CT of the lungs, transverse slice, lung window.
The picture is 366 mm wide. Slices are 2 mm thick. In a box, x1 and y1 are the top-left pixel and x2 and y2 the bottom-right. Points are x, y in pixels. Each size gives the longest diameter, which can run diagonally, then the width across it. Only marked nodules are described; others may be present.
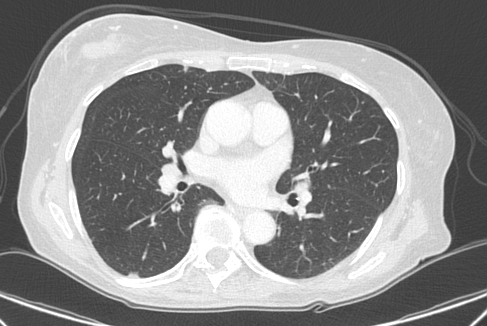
On this image: There are three pulmonary nodules on this slice. (1) Nodule, 7 by 4 mm, in the right mid lung, posterior, within x1=129 y1=272 x2=138 y2=277. (2) Nodule, 5 mm, in the right mid lung, anteriorly, abutting the pleura, at (185, 69). (3) Nodule, 3 mm, in the left mid zone, anterior, close to the pleura, at (363, 102).
Impression: Three pulmonary nodules in both lungs, the largest 7 mm on this slice.